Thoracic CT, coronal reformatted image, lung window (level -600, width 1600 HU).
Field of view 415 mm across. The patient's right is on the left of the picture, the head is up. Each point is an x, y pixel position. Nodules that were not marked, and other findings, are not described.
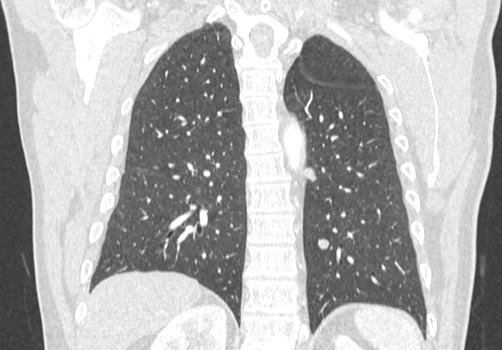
- Findings: This plane shows two pulmonary nodules. (1) 1.3 x 0.7 cm solid lesion in the left mid lung, at (310, 173). (2) 0.9 x 0.8 cm nodule in the left lower zone, at (324, 244).
- Impression: Multiple pulmonary nodules in the left lung, up to 1.3 cm here.